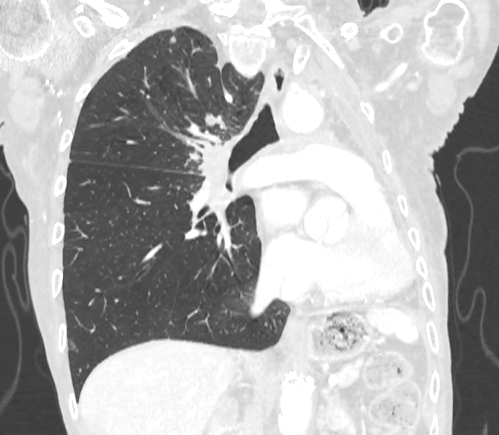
Thoracic CT, contrast-enhanced, coronal reformat, lung window settings.
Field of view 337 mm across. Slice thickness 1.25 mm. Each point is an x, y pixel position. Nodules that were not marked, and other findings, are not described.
{"findings": "This plane shows a pulmonary nodule of about 4 mm in the right lung.", "position": "(173, 39).", "impression": "Right lung: pulmonary nodule, mean diameter 4 mm."}